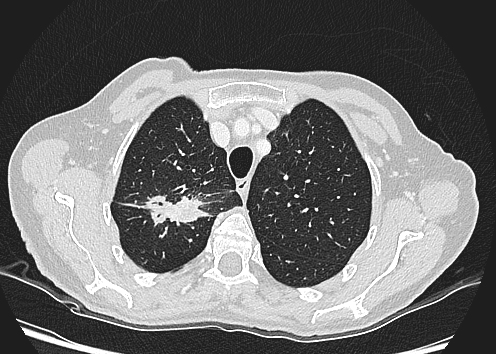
Thoracic CT with intravenous contrast, axial slice, lung window settings.
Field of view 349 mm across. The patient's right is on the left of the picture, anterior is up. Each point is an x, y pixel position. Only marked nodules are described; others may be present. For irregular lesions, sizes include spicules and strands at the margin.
A solid lung mass is seen in the right upper lobe; it measures about 49 x 26 mm on this slice. Location on the image: (186, 211).